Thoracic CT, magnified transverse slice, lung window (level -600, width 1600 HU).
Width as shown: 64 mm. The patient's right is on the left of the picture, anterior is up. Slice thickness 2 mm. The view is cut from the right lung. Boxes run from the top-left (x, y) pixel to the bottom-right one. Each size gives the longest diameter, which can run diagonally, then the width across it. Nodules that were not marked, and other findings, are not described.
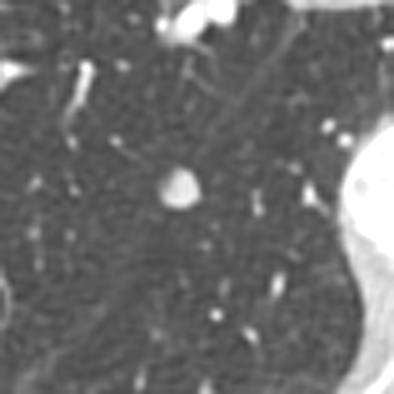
{"findings": "This slice shows a solid lung nodule of about 0.7 x 0.6 cm in the right lung, away from the chest wall.", "position": "(165, 170) to (203, 213)."}